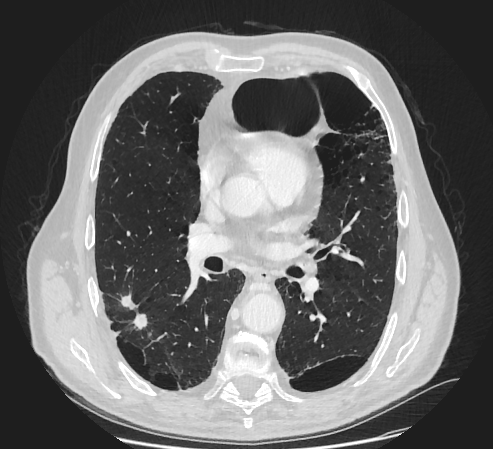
Chest CT, contrast-enhanced, transverse slice through the mid lungs, lung window (level -450, width 1500 HU).
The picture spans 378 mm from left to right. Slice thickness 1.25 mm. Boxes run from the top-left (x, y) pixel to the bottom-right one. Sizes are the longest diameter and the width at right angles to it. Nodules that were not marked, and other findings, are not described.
FINDINGS: This slice shows at least two nodules. (1) 1.4 x 1.1 cm cluster of touching nodules or irregular nodule in the right mid zone, posterior, peripheral, within (122, 295) to (139, 310). (2) Solid nodule, 1.4 x 1.1 cm, in the right mid lung, posteriorly, subpleural, within (133, 312) to (146, 329).
Impression: Multiple pulmonary nodules in the right lung, up to 1.4 cm here.